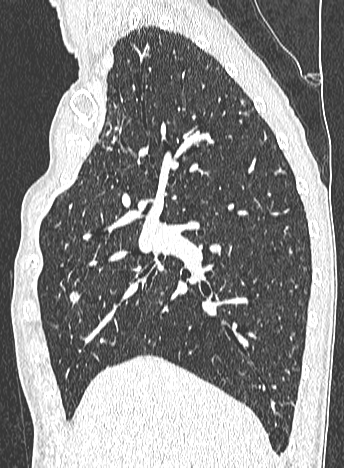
CT of the lungs with intravenous contrast, sagittal reconstruction, lung window (level -600, width 1500 HU).
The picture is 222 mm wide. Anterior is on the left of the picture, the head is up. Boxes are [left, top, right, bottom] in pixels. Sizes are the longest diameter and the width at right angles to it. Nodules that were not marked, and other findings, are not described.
There is a solid nodule in the lung, anterior, measuring about 7 mm. It lies within [71, 292, 79, 301].